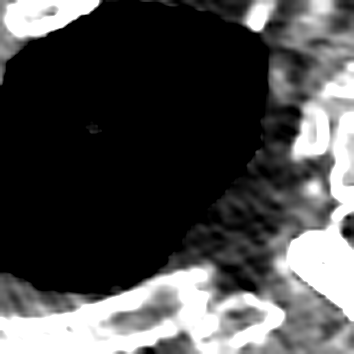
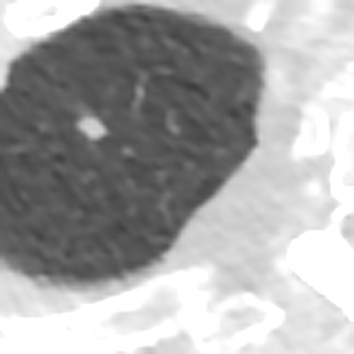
CT of the chest, one lung nodule in several planes.
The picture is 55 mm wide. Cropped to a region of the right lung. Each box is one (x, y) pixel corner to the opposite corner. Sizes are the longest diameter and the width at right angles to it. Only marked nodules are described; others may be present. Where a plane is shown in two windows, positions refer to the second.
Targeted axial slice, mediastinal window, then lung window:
A lung nodule is seen in the right lung; it measures about 4 mm on this slice. Location on the image: (79, 118) to (104, 139).
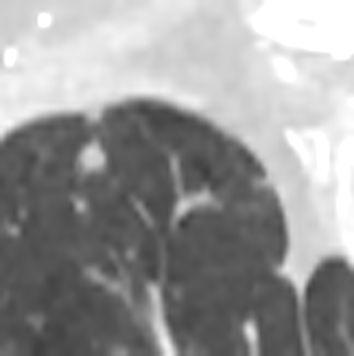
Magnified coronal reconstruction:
A lung nodule is seen in the right lung; it measures about 4 mm on this plane. It lies within (82, 146) to (103, 169).
Summary: Lung nodule in the right lung. It has a volume of about 32 mm³ and a craniocaudal extent of 4 mm.